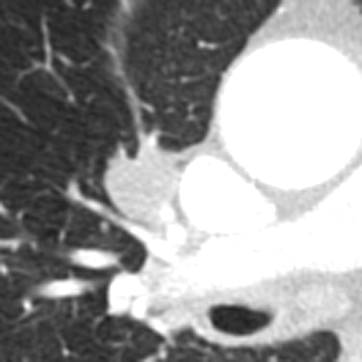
Thoracic CT, four magnified axial slices from top to bottom, lung window settings.
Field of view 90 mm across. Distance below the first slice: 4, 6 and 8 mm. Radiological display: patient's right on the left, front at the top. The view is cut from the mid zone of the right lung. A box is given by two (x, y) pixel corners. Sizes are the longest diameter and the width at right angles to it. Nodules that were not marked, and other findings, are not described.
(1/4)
A solid pulmonary nodule is seen in the right mid zone, against the mediastinum or hilum; it measures about 2.0 x 1.6 cm on this slice. It is of uniform soft-tissue density and hides the vessels within it. Position: (107, 146)-(172, 224).
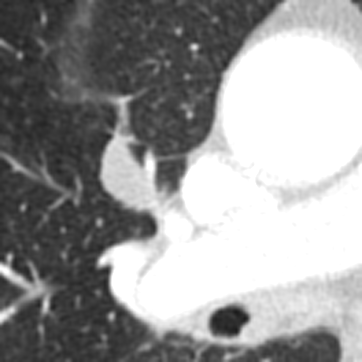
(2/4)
A solid pulmonary nodule is seen in the right mid zone; it measures about 1.9 x 1.0 cm on this slice. Position: (100, 140)-(155, 207).
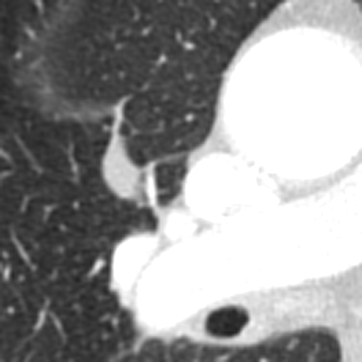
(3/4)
Solid pulmonary nodule in the right mid zone, about 1.4 x 0.8 cm. It lies within (104, 143)-(136, 196).
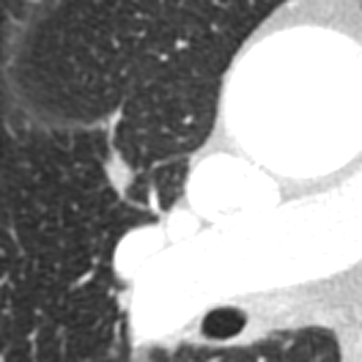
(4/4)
There is a solid pulmonary nodule in the right mid zone, measuring about 1.0 x 0.7 cm. Location on the image: (104, 156)-(131, 194).
Conclusion: Solid pulmonary nodule in the right mid zone, up to 2.0 cm on these images.